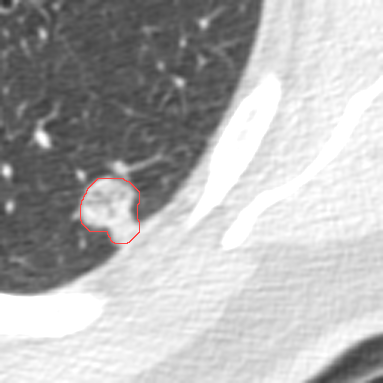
Thoracic CT, enlarged axial slice, lung window (level -550, width 1400 HU).
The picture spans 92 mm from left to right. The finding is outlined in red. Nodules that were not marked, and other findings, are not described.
Findings: A solid nodule is seen in the lung, against the costal pleura; it measures about 16 x 15 mm on this slice.